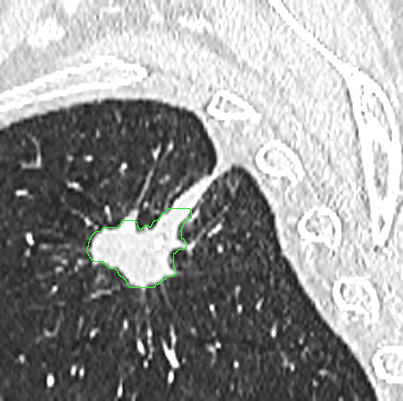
Thoracic CT, enlarged sagittal reconstruction, lung window settings.
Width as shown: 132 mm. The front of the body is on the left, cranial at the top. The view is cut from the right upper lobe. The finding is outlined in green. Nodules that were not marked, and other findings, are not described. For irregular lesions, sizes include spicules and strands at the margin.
{"findings": "An irregular solid lung mass is seen in the right upper lobe; it measures about 36 by 23 mm on this plane.", "appearance": "It is of uniform soft-tissue density and hides the vessels within it."}